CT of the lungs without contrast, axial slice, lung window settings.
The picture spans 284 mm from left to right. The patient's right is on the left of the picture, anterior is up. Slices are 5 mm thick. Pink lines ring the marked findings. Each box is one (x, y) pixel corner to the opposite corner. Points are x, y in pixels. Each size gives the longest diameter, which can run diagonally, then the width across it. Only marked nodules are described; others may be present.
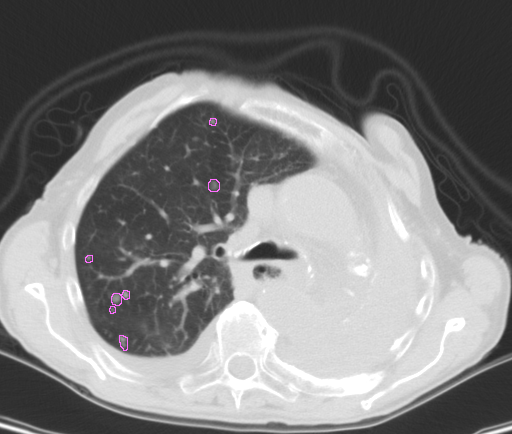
Findings: This slice shows seven pulmonary nodules. (1) Nodule, 0.4 x 0.3 cm, in the right lung, peripheral, at (89, 258). (2) Nodule, 0.3 x 0.3 cm, in the right lung, posterior, at (112, 309). (3) 0.6 x 0.5 cm nodule in the right lung, posterior, within (112, 294) to (120, 304). (4) 0.8 x 0.4 cm nodule in the right lung, posteriorly, close to the pleura, within (120, 336) to (126, 349). (5) 0.4 x 0.4 cm nodule in the right lung, posterior, away from the chest wall, within (122, 291) to (128, 298). (6) 0.3 x 0.3 cm nodule, anteriorly, subpleural, at (213, 121). (7) 0.6 x 0.6 cm nodule, surrounded by aerated lung, within (209, 180) to (218, 190).
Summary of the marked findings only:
Seven pulmonary nodules, the largest 0.8 cm on this slice.